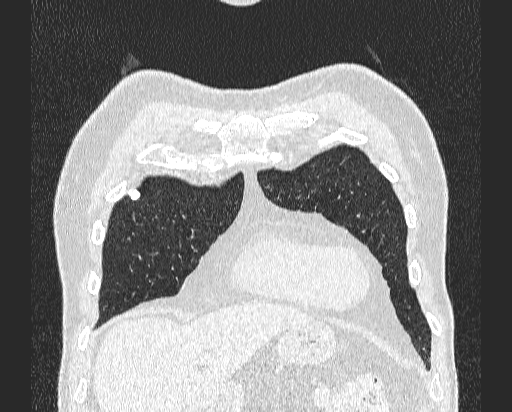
CT of the chest, coronal reconstruction, lung window (level -550, width 1400 HU).
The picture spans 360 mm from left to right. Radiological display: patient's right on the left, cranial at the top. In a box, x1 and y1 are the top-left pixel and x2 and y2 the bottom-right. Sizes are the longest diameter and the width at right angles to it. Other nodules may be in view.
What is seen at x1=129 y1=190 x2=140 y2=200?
Rounded calcified nodule in the mid zone of the right lung, about 9 mm.